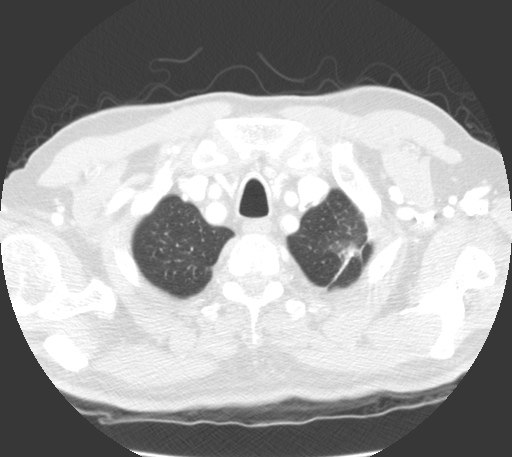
Thoracic CT, series of four axial images, cranial to caudal, lung window.
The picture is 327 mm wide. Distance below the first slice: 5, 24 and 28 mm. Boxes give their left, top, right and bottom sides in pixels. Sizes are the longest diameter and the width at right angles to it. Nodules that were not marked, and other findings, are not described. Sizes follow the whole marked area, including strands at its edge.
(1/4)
Solid mass in the left apical zone, about 1.1 x 1.0 cm. It is larger on the slices below. Position: left=344, top=243, right=359, bottom=257.
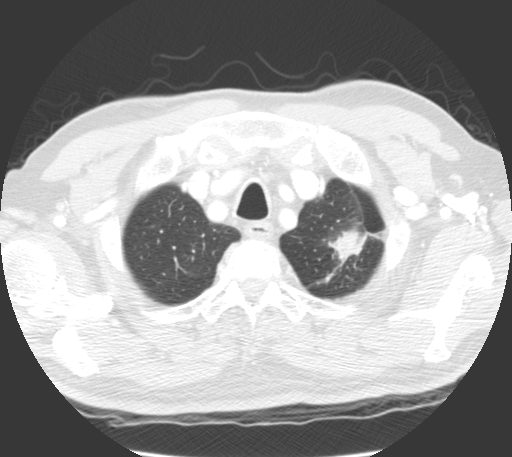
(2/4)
A solid mass is seen in the left apical lung; it measures about 2.6 x 2.1 cm on this slice. It is larger on the slices below. It lies within left=328, top=227, right=366, bottom=264.
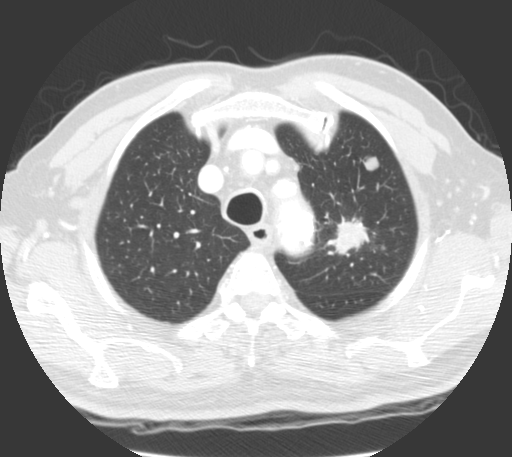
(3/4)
There are two pulmonary lesions on this slice. (1) Solid mass, 3.0 x 2.5 cm, in the left apical zone, within left=328, top=216, right=370, bottom=255. (2) 1.2 x 1.0 cm solid nodule in the left upper zone, anterior, within left=364, top=155, right=379, bottom=172.
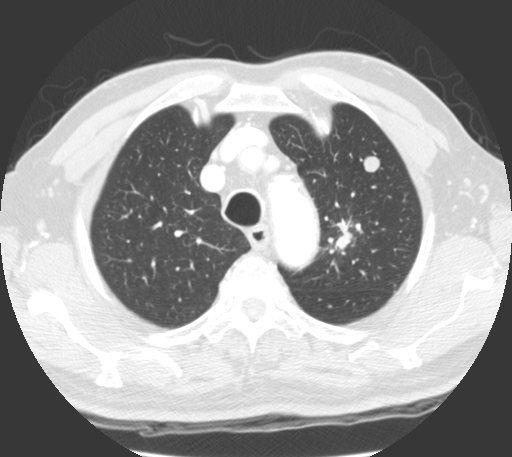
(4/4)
There are two pulmonary nodules on this slice. (1) 1.4 x 0.8 cm solid mass in the left apical lung, within left=335, top=233, right=352, bottom=249. (2) 1.2 x 1.1 cm solid nodule in the upper zone of the left lung, anteriorly, within left=363, top=157, right=380, bottom=172.
Summary: Two lesions are seen on these slices in the left lung.